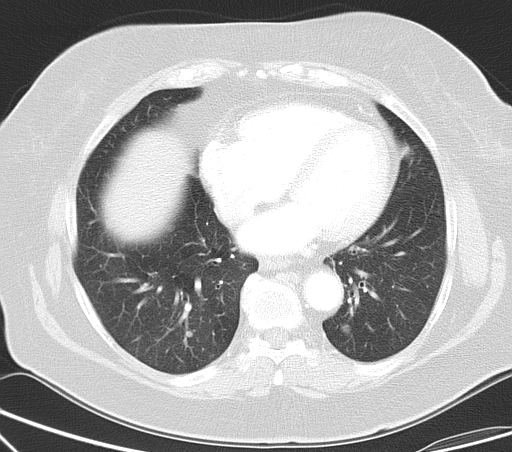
CT of the chest, axial slice, lung window (level -550, width 1400 HU).
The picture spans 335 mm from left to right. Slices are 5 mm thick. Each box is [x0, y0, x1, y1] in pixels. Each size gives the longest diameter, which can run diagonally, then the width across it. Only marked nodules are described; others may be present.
Findings: Two nodules are seen on this slice. (1) 5 mm pulmonary nodule in the right lower lung, posterior, surrounded by aerated lung, within [186, 331, 193, 337]. (2) 6 mm pulmonary nodule in the left lower zone, posteriorly, within [344, 326, 352, 333].
Summary: Multiple pulmonary nodules in both lungs, up to 6 mm here.